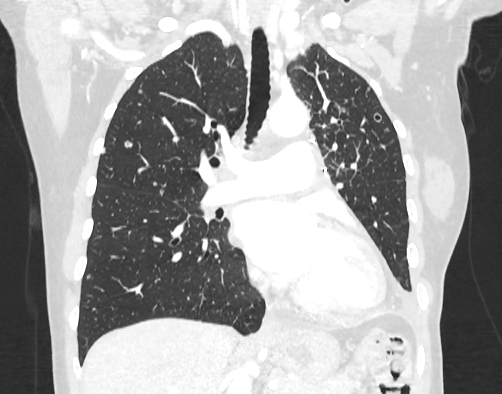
CT of the chest with intravenous contrast, coronal reformatted image, lung window.
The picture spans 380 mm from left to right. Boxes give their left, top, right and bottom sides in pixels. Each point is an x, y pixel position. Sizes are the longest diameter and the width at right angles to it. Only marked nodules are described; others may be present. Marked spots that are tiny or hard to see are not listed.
FINDINGS: At least five nodules are seen on this plane. (1) Pulmonary nodule, 4 mm, in the right lung, at (104, 150). (2) 10 by 6 mm cluster of touching nodules or irregular nodule in the right lung, within left=125, top=137, right=133, bottom=147. (3) Pulmonary nodule, 3 mm, in the right upper zone, at (141, 92). (4) Pulmonary nodule, 4 mm, in the upper zone of the left lung, at (369, 89). (5) 7 mm pulmonary nodule in the left upper lung, within left=374, top=114, right=382, bottom=121.
Summary: Multiple pulmonary nodules in both lungs, up to 10 mm here.